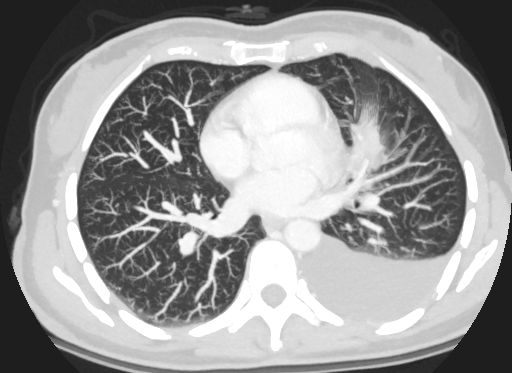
Thoracic CT with intravenous contrast, axial maximum intensity projection, 10 mm slab, lung window (level -450, width 1500 HU).
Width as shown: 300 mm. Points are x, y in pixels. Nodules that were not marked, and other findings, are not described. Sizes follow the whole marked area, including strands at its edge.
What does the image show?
Solid lung mass in the left lung, about 4.4 x 3.0 cm.
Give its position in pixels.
Position: (371, 151).